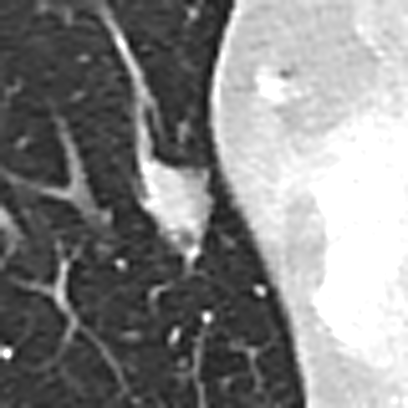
Thoracic CT, targeted transverse slice, lung window settings.
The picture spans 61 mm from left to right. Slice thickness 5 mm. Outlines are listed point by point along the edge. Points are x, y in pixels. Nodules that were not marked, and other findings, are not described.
On this image: A solid nodule is seen in the lung; it measures about 14 by 10 mm on this slice. It is dense throughout, with no ground-glass part. Its outline runs through (150, 164) (143, 195) (159, 227) (188, 244) (206, 238) (213, 216) (207, 180).
Conclusion: Solid nodule in the lung, 14 mm.